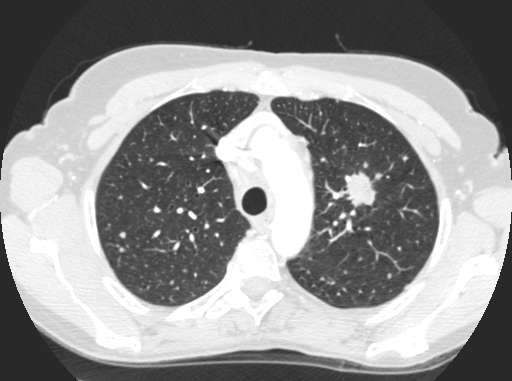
Thoracic CT, axial slice, lung window (level -550, width 1400 HU).
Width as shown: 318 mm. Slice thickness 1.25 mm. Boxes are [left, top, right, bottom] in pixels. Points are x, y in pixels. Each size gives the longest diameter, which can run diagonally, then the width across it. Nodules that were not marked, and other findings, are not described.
There are two pulmonary nodules on this slice. (1) Nodule, 5 mm, in the upper zone of the right lung, at (123, 235). (2) Solid nodule, 21 by 17 mm, in the left upper lobe, away from the chest wall, within [349, 174, 374, 205].